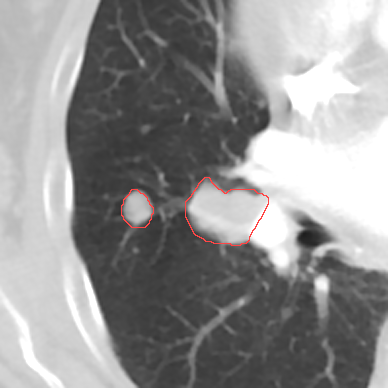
CT of the chest, targeted axial slice, lung window settings.
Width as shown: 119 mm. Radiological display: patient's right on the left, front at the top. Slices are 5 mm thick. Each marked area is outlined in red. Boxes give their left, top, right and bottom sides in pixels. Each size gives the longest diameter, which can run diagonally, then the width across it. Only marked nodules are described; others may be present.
This slice shows two pulmonary nodules. (1) Nodule, 11 x 9 mm, surrounded by aerated lung, within left=123, top=191, right=151, bottom=225. (2) Solid nodule, 25 x 22 mm, against the mediastinum or hilum, within left=187, top=179, right=266, bottom=243.